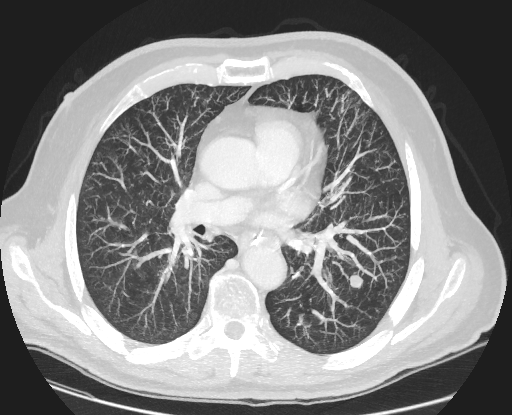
Thoracic CT, contrast-enhanced, 11 mm axial MIP, lung window (level -450, width 1500 HU).
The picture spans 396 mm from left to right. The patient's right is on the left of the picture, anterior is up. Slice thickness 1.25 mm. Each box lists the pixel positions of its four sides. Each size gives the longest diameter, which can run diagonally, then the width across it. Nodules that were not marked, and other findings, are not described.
Description: There is a solid lung nodule in the left lung, posterior, measuring about 1.4 x 1.2 cm. Position: left=350, top=272, right=364, bottom=289.
Conclusion: Left lung: solid lung nodule, 1.4 cm.